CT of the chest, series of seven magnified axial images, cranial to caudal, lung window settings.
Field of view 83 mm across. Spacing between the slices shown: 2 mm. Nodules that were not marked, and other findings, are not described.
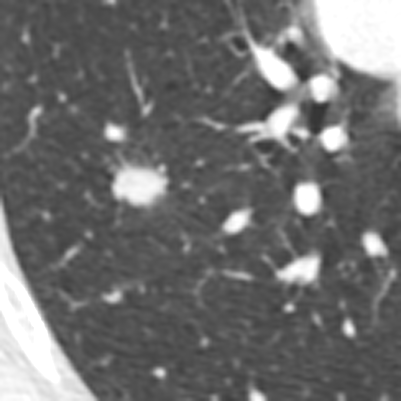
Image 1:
A solid nodule is seen in the lung; it measures about 12 x 9 mm on this slice. This slice passes near its upper edge.
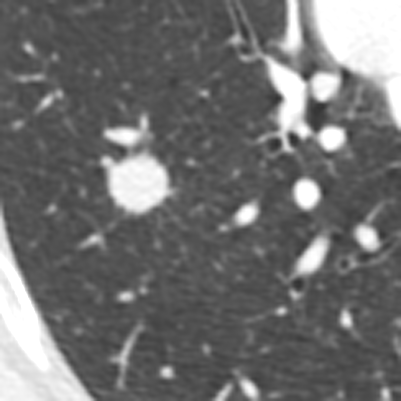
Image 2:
About 13 x 12 mm here.
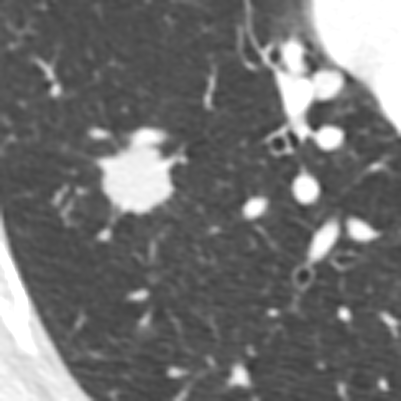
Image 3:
The nodule measures about 17 x 14 mm here.
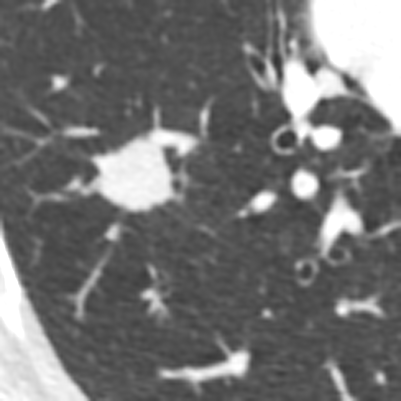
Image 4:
About 16 x 15 mm here. It is dense throughout, with no ground-glass part.
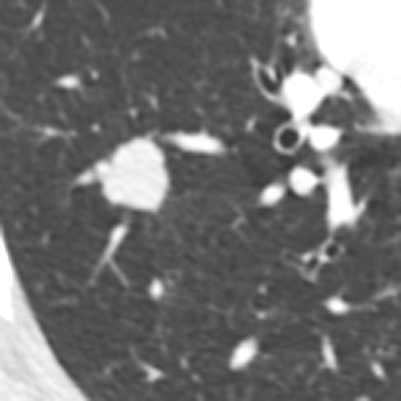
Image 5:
The nodule measures about 16 x 14 mm here.
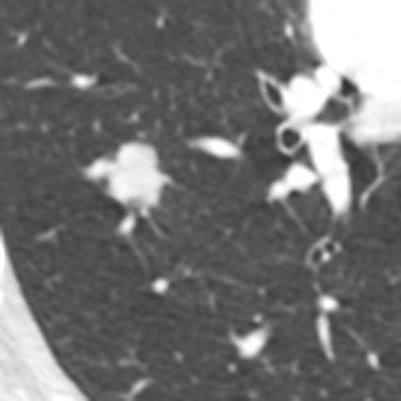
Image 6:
About 14 x 11 mm here.
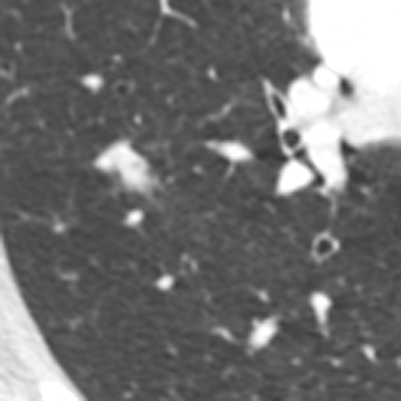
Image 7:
It measures about 10 x 5 mm on this slice. It is larger on the slices above.
Summary: Solid nodule in the lung. It has a volume of about 1.7 mL and a craniocaudal extent of 16 mm.